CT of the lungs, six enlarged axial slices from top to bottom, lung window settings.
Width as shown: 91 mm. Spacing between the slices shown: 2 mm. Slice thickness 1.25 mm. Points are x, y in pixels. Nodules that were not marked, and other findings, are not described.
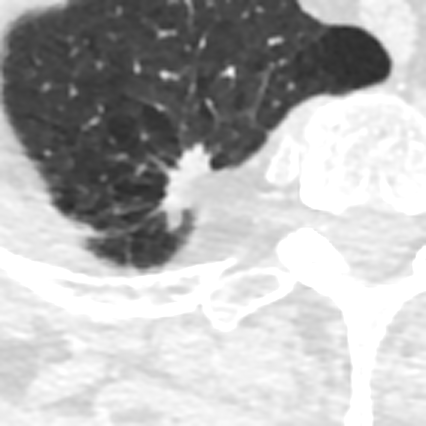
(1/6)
Solid nodule in the lung, about 1.6 x 0.8 cm. It is of uniform soft-tissue density and hides the vessels within it.
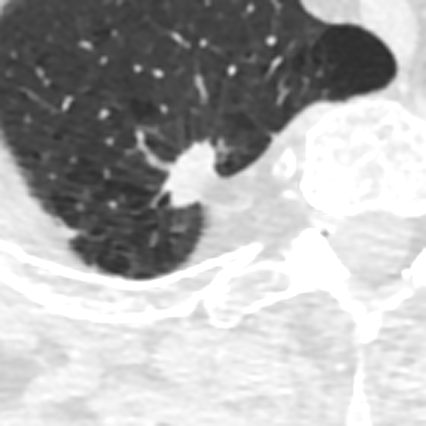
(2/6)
There is a solid nodule in the lung, measuring about 1.5 x 1.1 cm.
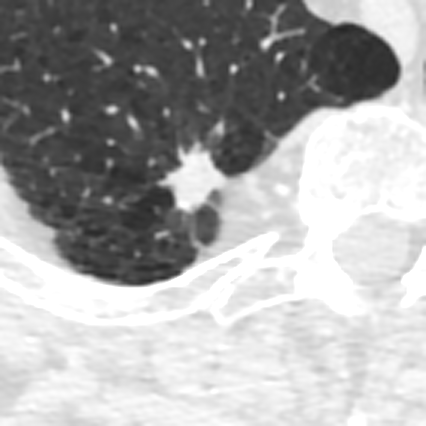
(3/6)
Solid nodule in the lung, about 1.4 x 1.3 cm.
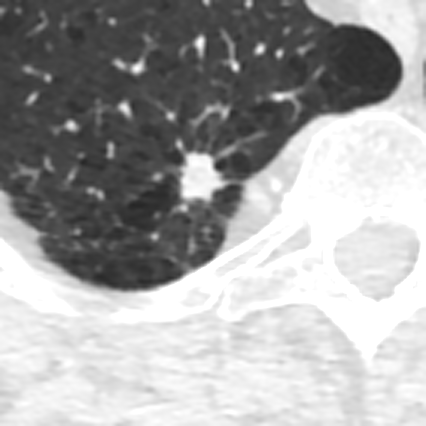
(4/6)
This slice shows a solid nodule of about 1.2 x 1.1 cm in the lung.
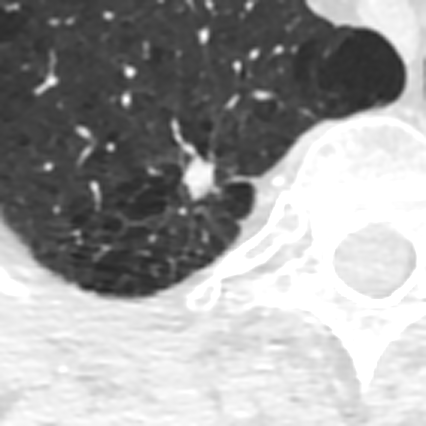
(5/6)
A solid nodule is seen in the lung; it measures about 1.0 x 0.7 cm on this slice. It is larger on the slices above.
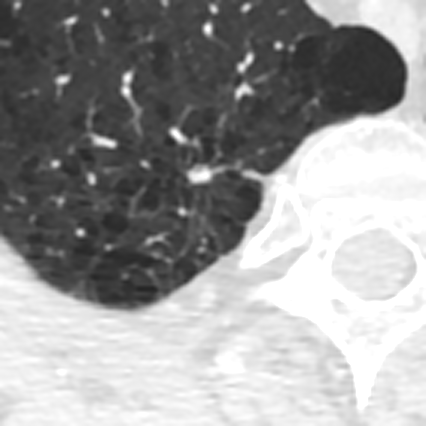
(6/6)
A solid nodule is seen in the lung; it measures about 0.5 x 0.5 cm on this slice. This slice passes near its lower edge. Position: (201, 175).
Impression: Solid nodule in the lung. It is 1.5 x 1.1 cm at its widest and spans 12 mm craniocaudally.